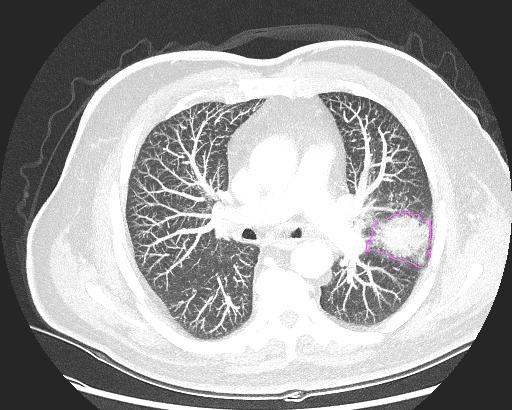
Chest CT with intravenous contrast, axial maximum intensity projection, 12 mm slab, lung window.
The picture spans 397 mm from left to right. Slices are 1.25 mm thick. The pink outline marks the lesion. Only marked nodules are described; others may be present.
FINDINGS: Solid mass in the left mid lung, about 5.3 x 4.8 cm.
Summary: Left mid zone: solid mass, 5.3 cm.